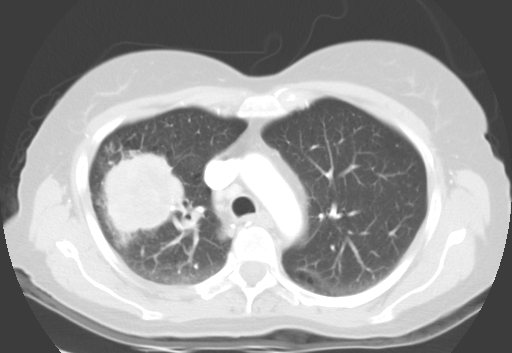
CT of the lungs, contrast-enhanced, axial slice, lung window.
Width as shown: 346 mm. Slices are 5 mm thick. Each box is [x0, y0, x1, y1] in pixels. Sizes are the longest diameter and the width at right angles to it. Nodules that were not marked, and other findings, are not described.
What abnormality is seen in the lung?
This slice shows a solid lung mass of about 68 x 57 mm in the upper zone of the right lung.
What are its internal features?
It is of uniform soft-tissue density and hides the vessels within it.
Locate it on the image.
Its bounding box is [102, 152, 185, 247].